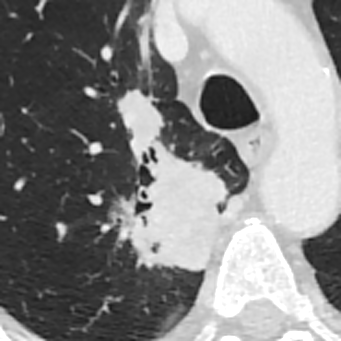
CT of the chest, enlarged axial slice, lung window (level -450, width 1500 HU).
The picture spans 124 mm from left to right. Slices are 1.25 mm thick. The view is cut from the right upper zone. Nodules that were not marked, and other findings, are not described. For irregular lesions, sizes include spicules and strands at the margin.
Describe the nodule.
This slice shows a group of merging nodules or irregular mass of about 7.0 x 4.6 cm in the right upper zone, abutting the mediastinal or hilar structures.
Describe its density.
It is dense throughout, with no ground-glass part.